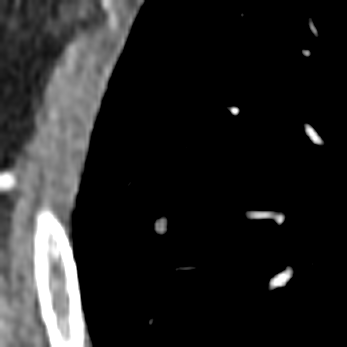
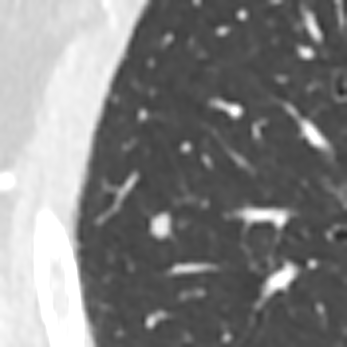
Chest CT, several views of one nodule.
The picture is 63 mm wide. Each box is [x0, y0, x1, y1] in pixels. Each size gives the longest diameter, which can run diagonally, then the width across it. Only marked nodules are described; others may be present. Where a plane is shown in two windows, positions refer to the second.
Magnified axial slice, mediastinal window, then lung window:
This slice shows a nodule of about 0.5 x 0.4 cm in the lung. Position: [150, 213, 172, 240].
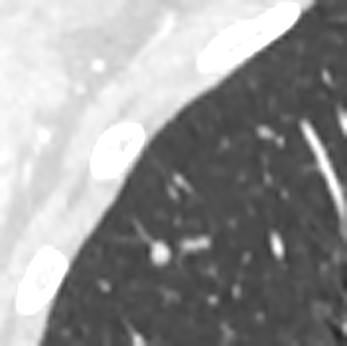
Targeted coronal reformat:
There is a nodule in the lung, measuring about 0.4 x 0.4 cm. Location on the image: [151, 247, 172, 268].
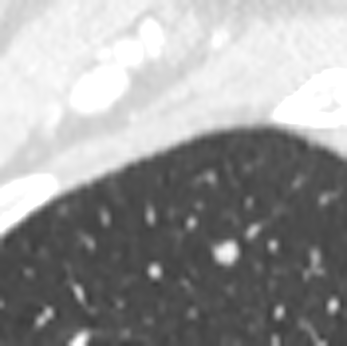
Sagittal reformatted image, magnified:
Nodule in the lung, about 0.5 x 0.4 cm. Location on the image: [214, 247, 239, 268].
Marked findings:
Nodule in the lung. It measures 0.5 x 0.4 cm on its widest slice and 4 mm from top to bottom, volume about 51 mm³.